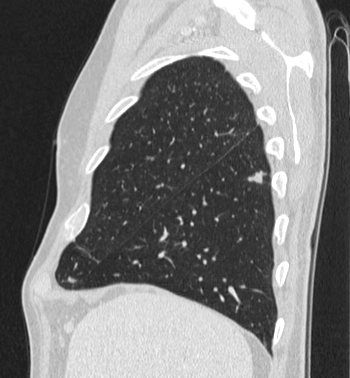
Thoracic CT, contrast-enhanced, sagittal reconstruction, lung window (level -450, width 1500 HU).
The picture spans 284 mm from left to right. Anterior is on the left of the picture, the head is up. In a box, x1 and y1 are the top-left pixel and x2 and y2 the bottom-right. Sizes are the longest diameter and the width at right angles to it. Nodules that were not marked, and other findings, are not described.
Description: An irregularly shaped solid nodule is seen in the mid zone, posteriorly; it measures about 1.4 x 1.0 cm on this plane. It is dense throughout, with no ground-glass part. It lies within x1=249 y1=171 x2=264 y2=183.
Summary: 1.4 cm solid nodule in the mid lung.